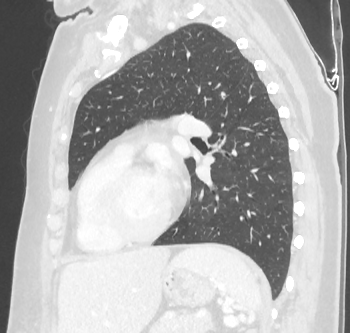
Chest CT, contrast-enhanced, sagittal reformat, lung window.
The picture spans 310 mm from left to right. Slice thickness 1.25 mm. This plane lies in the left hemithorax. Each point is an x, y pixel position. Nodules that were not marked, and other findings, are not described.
This plane shows a lung nodule of about 0.8 x 0.6 cm in the left upper zone, posteriorly. Position: (223, 94).